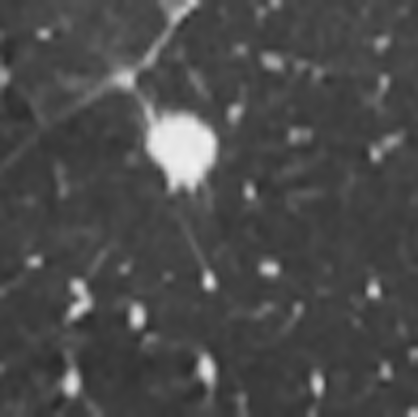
CT of the lungs, enlarged sagittal reformatted image, lung window settings.
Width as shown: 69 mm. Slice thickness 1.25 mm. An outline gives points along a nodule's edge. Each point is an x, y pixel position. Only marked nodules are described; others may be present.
FINDINGS: This plane shows a solid nodule of about 1.3 x 1.2 cm in the lung. It is of uniform soft-tissue density and hides the vessels within it. Outline: (178, 114) (148, 131) (144, 152) (157, 161) (169, 188) (198, 189) (213, 169) (220, 140) (210, 122) (197, 114).
Conclusion: Solid nodule in the lung, 1.3 cm.